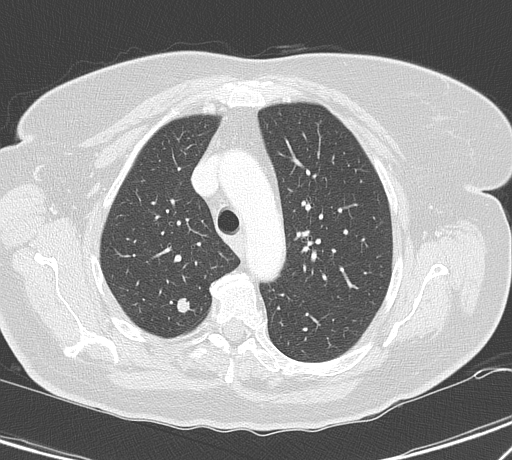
CT of the lungs, contrast-enhanced, an overview slice, then enlarged views.
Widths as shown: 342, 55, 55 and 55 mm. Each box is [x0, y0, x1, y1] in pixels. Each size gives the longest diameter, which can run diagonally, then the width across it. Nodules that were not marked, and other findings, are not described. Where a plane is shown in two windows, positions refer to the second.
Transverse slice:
This slice shows a solid lung nodule of about 10 x 9 mm in the right upper lung, posterior. Position: [177, 299, 189, 313].
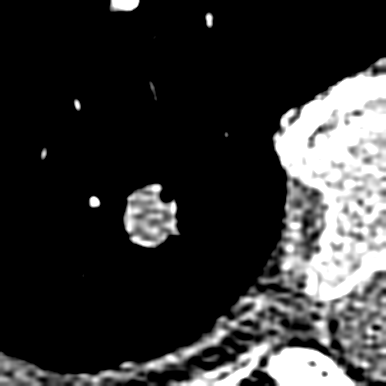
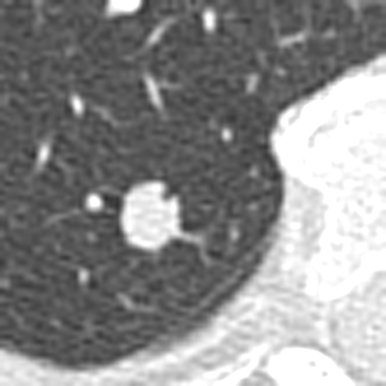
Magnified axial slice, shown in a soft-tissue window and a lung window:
A solid lung nodule is seen in the upper zone of the right lung; it measures about 10 x 9 mm on this slice. Position: [121, 186, 180, 255].
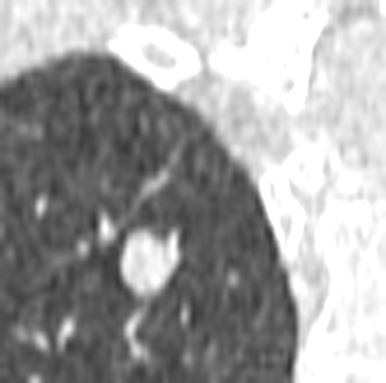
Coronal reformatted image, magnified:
This plane shows a solid lung nodule of about 10 x 9 mm in the right upper lung. Its bounding box is [126, 230, 182, 298].
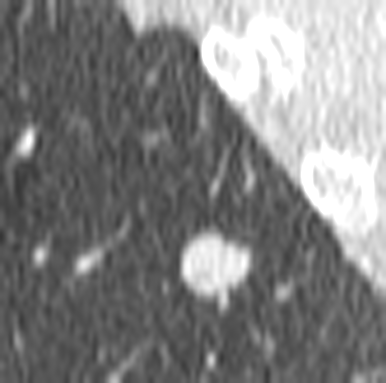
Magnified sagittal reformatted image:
Solid lung nodule in the upper zone of the right lung, about 11 x 10 mm. It lies within [181, 230, 252, 298].
Impression: Solid lung nodule in the right upper lung. It measures 10 x 9 mm on its widest slice and 10 mm from top to bottom, volume about 460 mm³.